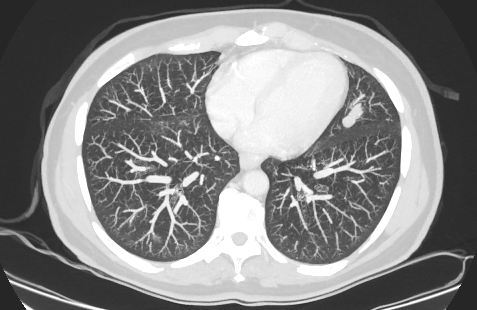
CT of the chest, contrast-enhanced, 11 mm axial MIP, lung window.
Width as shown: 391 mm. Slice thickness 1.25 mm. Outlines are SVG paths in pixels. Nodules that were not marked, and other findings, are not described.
Findings: Solid nodule in the left lower lung, about 22 x 10 mm. Outline: M360 105L353 108V110L344 118L343 123L346 127H349L354 123L356 116L360 112Z.
Summary: 22 mm solid nodule in the lower zone of the left lung.